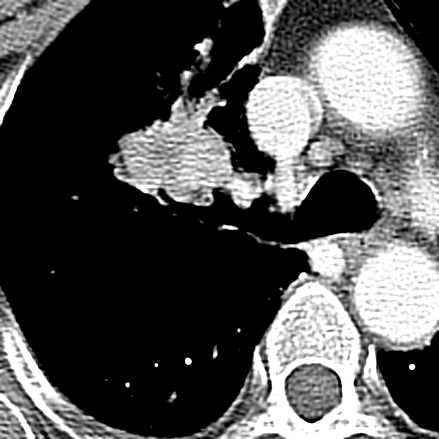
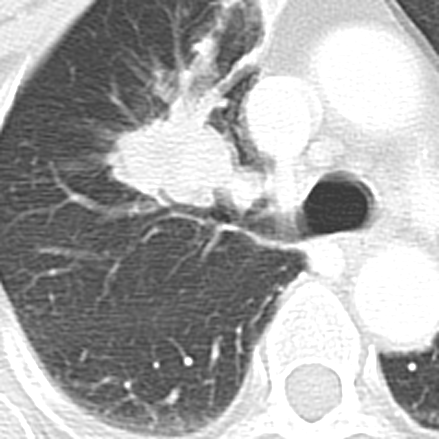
CT of the chest, enlarged axial slice, shown in a soft-tissue window and a lung window.
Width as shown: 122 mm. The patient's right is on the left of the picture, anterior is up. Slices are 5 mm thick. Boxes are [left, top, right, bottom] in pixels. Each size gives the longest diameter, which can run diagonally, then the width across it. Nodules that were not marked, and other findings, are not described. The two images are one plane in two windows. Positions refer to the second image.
{"findings": "This slice shows a solid mass of about 33 by 24 mm in the lung.", "appearance": "On the soft-tissue window it remains visible, about 110 HU.", "position": "[116, 116, 231, 202].", "impression": "33 mm solid mass in the lung."}